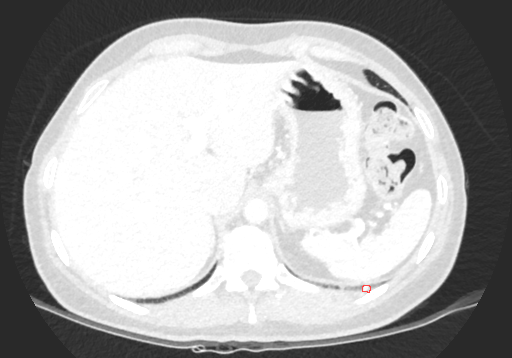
CT of the lungs with intravenous contrast, axial slice, lung window (level -550, width 1400 HU).
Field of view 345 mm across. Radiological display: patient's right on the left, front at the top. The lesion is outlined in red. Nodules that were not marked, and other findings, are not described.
- Findings: A nodule is seen in the left lower lung, abutting the pleura; it measures about 4 mm on this slice.
- Impression: Nodule in the left lower zone, 4 mm.